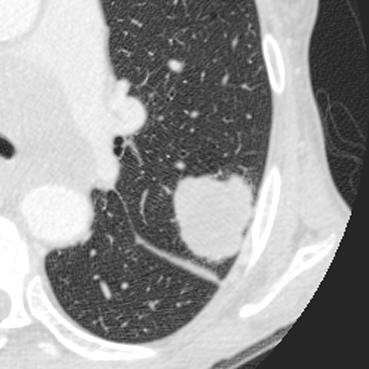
CT of the chest, magnified transverse slice, lung window settings.
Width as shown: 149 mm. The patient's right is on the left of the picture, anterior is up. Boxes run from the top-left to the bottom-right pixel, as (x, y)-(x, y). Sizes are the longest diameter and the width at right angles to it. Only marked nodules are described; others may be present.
This slice shows a solid mass of about 39 by 36 mm in the lung. Its bounding box is (174, 173)-(254, 262).